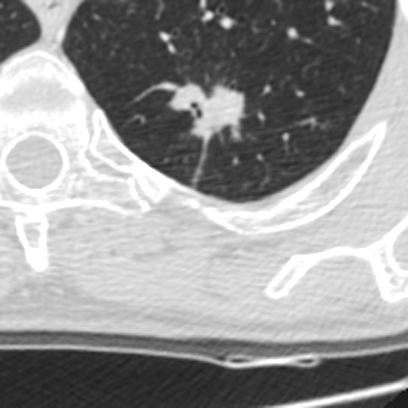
Chest CT, five magnified axial slices from top to bottom, lung window.
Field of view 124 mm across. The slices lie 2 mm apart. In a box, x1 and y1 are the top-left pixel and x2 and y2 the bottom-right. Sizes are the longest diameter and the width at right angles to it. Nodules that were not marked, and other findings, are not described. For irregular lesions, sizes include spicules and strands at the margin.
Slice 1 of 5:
This slice shows a solid nodule of about 22 x 17 mm in the lung. It is of uniform soft-tissue density and hides the vessels within it. Location on the image: x1=173 y1=83 x2=245 y2=136.
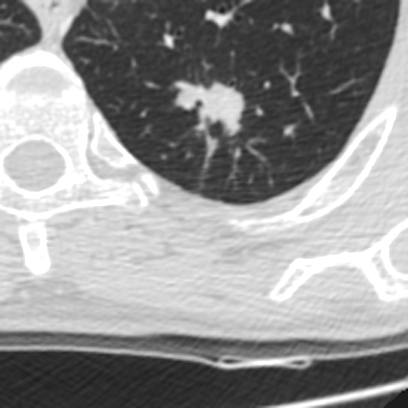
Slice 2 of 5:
At this level it is about 21 x 13 mm. It lies within x1=179 y1=83 x2=243 y2=134.
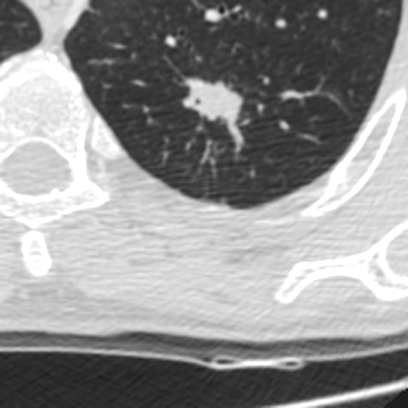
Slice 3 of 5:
It measures about 17 x 13 mm on this slice. Its bounding box is x1=186 y1=83 x2=241 y2=121.
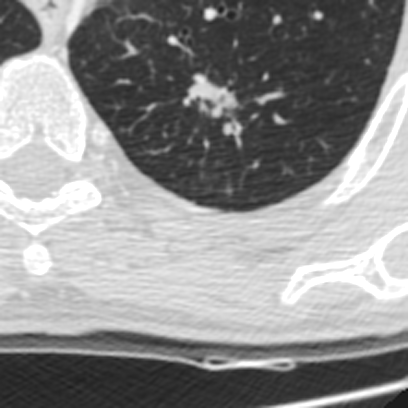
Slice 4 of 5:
At this level it is about 13 x 6 mm. This slice passes near its lower edge. Position: x1=190 y1=81 x2=230 y2=104.
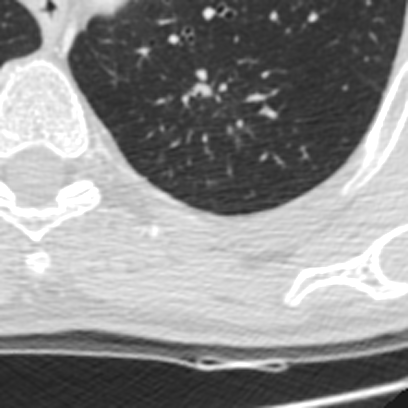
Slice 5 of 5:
About 7 x 5 mm here. This slice passes near its lower edge. Position: x1=192 y1=83 x2=213 y2=95.
IMPRESSION: Solid nodule in the lung, up to 22 mm on these images.